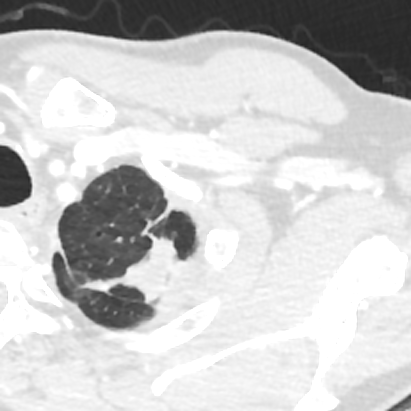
Thoracic CT, four magnified axial slices from top to bottom, lung window settings.
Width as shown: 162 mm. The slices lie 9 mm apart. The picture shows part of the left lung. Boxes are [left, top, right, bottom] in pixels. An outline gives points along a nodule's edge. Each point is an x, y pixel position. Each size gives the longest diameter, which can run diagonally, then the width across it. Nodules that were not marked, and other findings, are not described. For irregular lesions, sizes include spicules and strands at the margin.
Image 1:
Solid mass in the left lung, about 33 x 27 mm. Its bounding box is [125, 240, 198, 322].
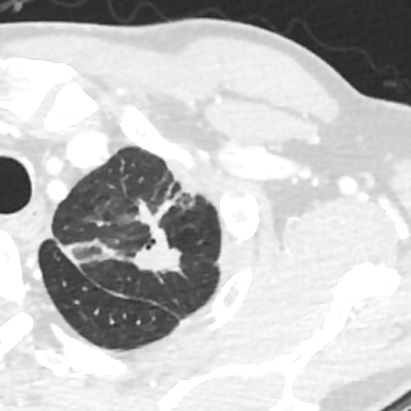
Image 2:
Solid mass in the left lung, about 30 x 17 mm. Its outline runs through 141,202 140,219 151,226 157,243 149,251 143,249 137,253 134,261 142,268 155,271 178,269 178,252 166,247 163,232.
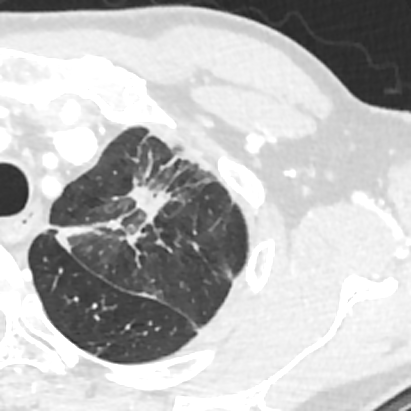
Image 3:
This slice shows a solid pulmonary nodule of about 16 x 15 mm in the left lung. Location on the image: [130, 187, 170, 225].
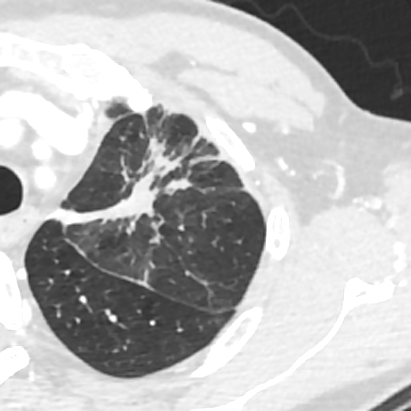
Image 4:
A solid mass is seen in the left lung; it measures about 44 x 19 mm on this slice. Its outline runs through 153,172 134,187 129,199 113,208 79,214 52,207 52,218 72,223 143,211 150,214 156,191 147,187.
Impression: Mass in the left lung, up to 44 mm on these images.